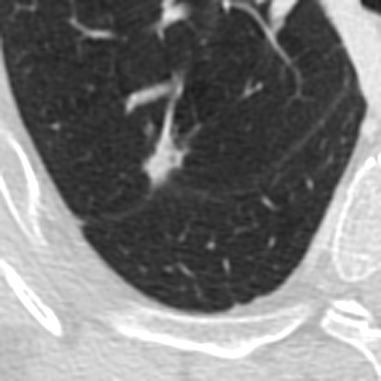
Thoracic CT, axial slice, magnified, lung window.
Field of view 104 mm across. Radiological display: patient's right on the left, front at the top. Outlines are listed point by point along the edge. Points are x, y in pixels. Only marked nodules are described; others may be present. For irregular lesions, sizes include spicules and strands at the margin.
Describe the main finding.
A lobulated or irregular solid nodule is seen in the lung, away from the chest wall; it measures about 2.1 x 1.0 cm on this slice.
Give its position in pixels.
Its edge follows 170,111 158,150 145,169 155,187 162,185 182,162 179,150 171,141.